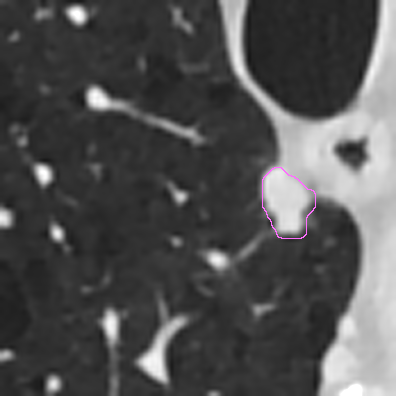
CT of the lungs, enlarged axial slice, lung window settings.
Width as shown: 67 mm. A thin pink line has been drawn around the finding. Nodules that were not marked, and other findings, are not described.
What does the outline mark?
There is an ovoid solid nodule in the lung, measuring about 12 by 8 mm.
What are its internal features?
It is of uniform soft-tissue density and hides the vessels within it.